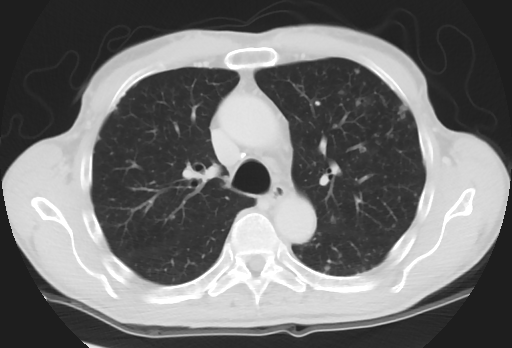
CT of the lungs, contrast-enhanced, series of seven axial images, cranial to caudal, lung window settings.
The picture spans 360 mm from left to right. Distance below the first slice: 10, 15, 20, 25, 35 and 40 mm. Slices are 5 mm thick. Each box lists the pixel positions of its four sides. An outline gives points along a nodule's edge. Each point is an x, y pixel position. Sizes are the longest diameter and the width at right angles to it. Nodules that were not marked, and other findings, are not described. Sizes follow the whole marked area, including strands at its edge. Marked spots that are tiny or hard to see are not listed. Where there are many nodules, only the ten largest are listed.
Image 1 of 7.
This slice shows six pulmonary nodules. (1) 5 mm nodule in the left upper lung, posterior, in contact with the chest wall pleura, within left=323, top=265, right=329, bottom=271. (2) Nodule, 5 x 2 mm, in the left upper zone, anterior, within left=338, top=91, right=344, bottom=93. (3) Nodule, 4 mm, in the left upper zone, anterior, against the costal pleura, at (357, 71). (4) Nodule, 5 x 3 mm, in the upper zone of the left lung, anterior, surrounded by aerated lung, at (359, 102). (5) Nodule, 6 mm, in the left upper zone, away from the chest wall, within left=359, top=147, right=365, bottom=154. (6) Nodule, 12 x 8 mm, in the left upper zone, anteriorly, in contact with the chest wall pleura, within left=396, top=103, right=408, bottom=120.
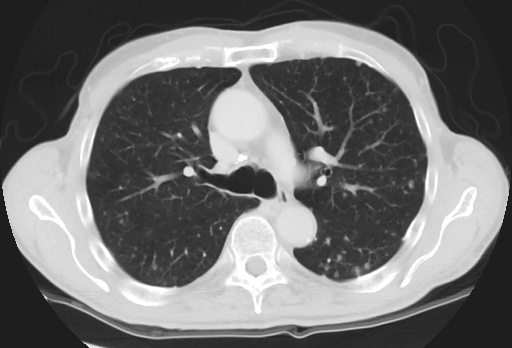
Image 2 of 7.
At least ten nodules are seen on this slice. (1) 5 x 3 mm nodule in the right lung, away from the chest wall, at (122, 221). (2) 5 mm nodule in the right upper lung, posteriorly, at (155, 266). (3) Irregular nodule or cluster of touching nodules, 7 x 5 mm, in the left lung, posterior, close to the pleura, within left=319, top=262, right=329, bottom=270. (4) Nodule, 5 x 3 mm, in the left lung, posterior, within left=333, top=273, right=340, bottom=277. (5) Nodule, 4 mm, in the left lung, posteriorly, at (340, 258). (6) Nodule, 4 x 2 mm, in the left lung, posterior, away from the chest wall, at (344, 252). (7) 5 mm nodule in the left lung, anterior, abutting the pleura, within left=355, top=61, right=361, bottom=67. (8) 4 mm nodule in the left lung, posterior, close to the pleura, at (387, 254). (9) Nodule, 4 mm, in the left upper lung, posterior, close to the pleura, at (394, 234). (10) 8 x 4 mm nodule in the left upper zone, subpleural, at (412, 183).
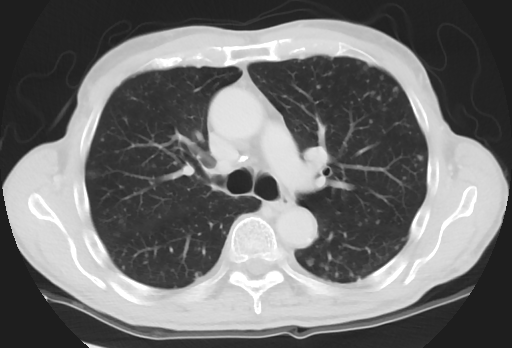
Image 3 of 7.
Numerous pulmonary nodules are seen on this slice. (1) 6 x 4 mm nodule in the right lung, posteriorly, within left=194, top=273, right=201, bottom=280. (2) Nodule, 8 x 6 mm, in the left lung, posteriorly, subpleural, within left=306, top=257, right=316, bottom=265. (3) 5 mm nodule in the left lung, anterior, surrounded by aerated lung, within left=316, top=85, right=322, bottom=89. (4) Nodule, 8 x 4 mm, in the left lung, posterior, subpleural, within left=320, top=263, right=329, bottom=271. (5) Nodule, 4 mm, in the left lung, anteriorly, away from the chest wall, at (371, 121). (6) Nodule, 4 mm, in the left lung, anterior, away from the chest wall, at (379, 98). (7) Nodule, 6 x 4 mm, in the left lung, anterior, close to the pleura, at (382, 78). (8) Irregular nodule or cluster of touching nodules, 7 x 4 mm, in the left lung, anterior, peripheral, within left=386, top=95, right=397, bottom=101. (9) Nodule, 5 mm, in the left lung, anterior, close to the pleura, at (396, 90). (10) 7 x 3 mm nodule in the left lung, subpleural, within left=416, top=153, right=422, bottom=162.
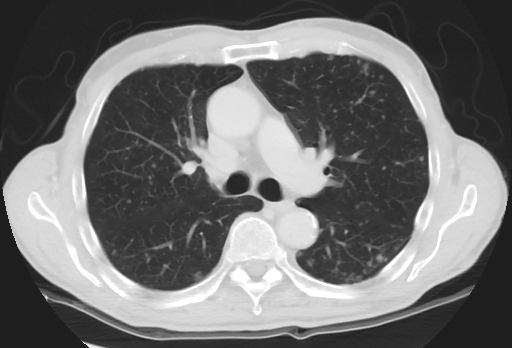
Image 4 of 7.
Numerous pulmonary lesions are seen on this slice. (1) 6 x 4 mm nodule in the right lung, posterior, subpleural, at (114, 252). (2) Nodule, 9 x 7 mm, in the right lung, posterior, within left=194, top=271, right=203, bottom=282. (3) 6 mm nodule in the left lung, posteriorly, peripheral, within left=306, top=258, right=314, bottom=266. (4) Nodule, 6 x 3 mm, in the left lung, anterior, in contact with the chest wall pleura, within left=327, top=56, right=334, bottom=60. (5) Cluster of touching nodules or irregular nodule, 11 x 6 mm, in the left lung, posteriorly, close to the pleura, within left=331, top=260, right=341, bottom=274. (6) Irregular mass or group of merging nodules, 34 x 12 mm, in the mid zone of the left lung, posteriorly, outline (386, 257) (377, 255) (375, 261) (367, 262) (368, 268) (363, 269) (363, 274) (356, 274) (354, 271) (342, 272) (344, 281) (355, 282) (363, 279) (370, 270) (387, 261). (7) 10 x 8 mm irregular nodule or cluster of touching nodules in the left lung, anteriorly, close to the pleura, outline (363, 64) (362, 65) (363, 69) (360, 71) (360, 73) (365, 74) (374, 79) (375, 77) (374, 75) (370, 77) (369, 76) (369, 73) (367, 71) (368, 64). (8) 4 mm nodule in the left lung, anteriorly, surrounded by aerated lung, at (373, 93). (9) 4 mm nodule in the left lung, anterior, close to the pleura, at (382, 77). (10) 4 mm nodule in the left lung, at (422, 159).
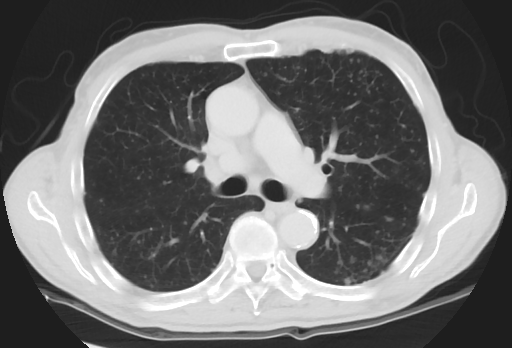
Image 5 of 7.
At least six nodules are seen on this slice. (1) Nodule, 4 mm, in the right mid zone, at (102, 200). (2) 4 mm nodule in the left lung, posteriorly, at (340, 263). (3) Nodule, 7 mm, in the left mid lung, posteriorly, within left=349, top=256, right=358, bottom=263. (4) 5 mm nodule in the left mid lung, away from the chest wall, within left=364, top=205, right=370, bottom=210. (5) Cluster of touching nodules or irregular nodule, 11 x 6 mm, in the left mid lung, posterior, within left=362, top=260, right=373, bottom=273. (6) 9 x 4 mm nodule in the left mid zone, surrounded by aerated lung, within left=383, top=216, right=395, bottom=222.
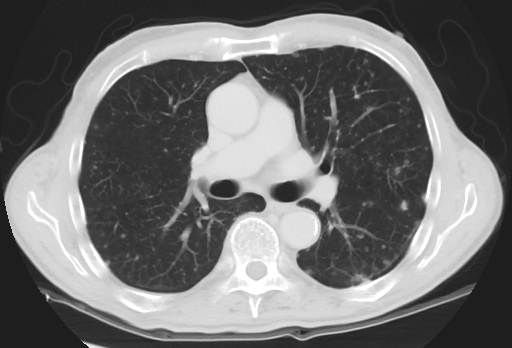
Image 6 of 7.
Numerous pulmonary nodules are seen on this slice. (1) 5 mm nodule in the right mid zone, away from the chest wall, within left=163, top=148, right=169, bottom=152. (2) 6 x 4 mm nodule in the mid zone of the left lung, anterior, against the costal pleura, within left=292, top=53, right=300, bottom=57. (3) 6 x 4 mm nodule in the mid zone of the left lung, posterior, abutting the mediastinal or hilar structures, within left=305, top=269, right=313, bottom=275. (4) Lesion, 15 x 8 mm, in the mid zone of the left lung, posteriorly, outline (350, 279) (352, 281) (359, 283) (367, 283) (371, 281) (369, 278) (365, 277) (359, 272) (356, 273). (5) Nodule, 5 mm, in the left mid lung, anterior, subpleural, at (366, 61). (6) Nodule, 6 x 4 mm, in the mid zone of the left lung, anterior, peripheral, within left=368, top=69, right=374, bottom=77. (7) Nodule, 6 x 4 mm, in the left mid lung, posterior, within left=384, top=260, right=391, bottom=265. (8) Nodule, 6 x 4 mm, in the left mid zone, at (398, 170). (9) 9 x 6 mm nodule in the left mid zone, close to the pleura, within left=400, top=198, right=407, bottom=210. (10) Nodule, 5 mm, in the mid zone of the left lung, surrounded by aerated lung, within left=403, top=160, right=409, bottom=165.
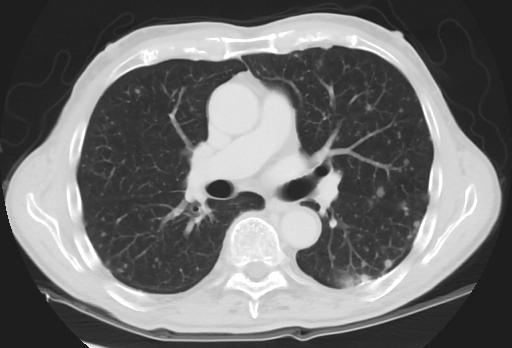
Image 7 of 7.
Numerous pulmonary nodules are seen on this slice. (1) 5 x 3 mm nodule in the mid zone of the right lung, posterior, peripheral, at (103, 233). (2) 6 x 3 mm nodule in the right mid zone, posterior, peripheral, within left=116, top=269, right=124, bottom=272. (3) Lesion, 24 x 14 mm, in the left mid zone, posterior, outline (338, 274) (338, 280) (343, 288) (349, 288) (371, 281) (371, 276) (363, 272) (354, 273) (349, 271) (342, 271). (4) Nodule, 5 mm, in the left mid zone, posterior, close to the pleura, within left=362, top=260, right=369, bottom=267. (5) Nodule, 6 mm, in the left mid zone, anterior, surrounded by aerated lung, within left=366, top=103, right=372, bottom=111. (6) Nodule, 10 x 6 mm, in the left mid zone, surrounded by aerated lung, within left=376, top=186, right=384, bottom=199. (7) 7 mm nodule in the mid zone of the left lung, posterior, in contact with the chest wall pleura, within left=383, top=257, right=391, bottom=267. (8) 10 x 5 mm nodule in the mid zone of the left lung, close to the pleura, within left=401, top=202, right=409, bottom=216. (9) Nodule, 6 x 4 mm, in the left mid zone, away from the chest wall, at (406, 161). (10) Irregular nodule or cluster of touching nodules, 16 x 6 mm, in the left mid lung, posteriorly, against the costal pleura, outline (419, 221) (413, 224) (414, 225) (413, 231) (407, 237) (407, 239) (410, 239) (417, 232).
Impression: Multiple pulmonary lesions in both lungs.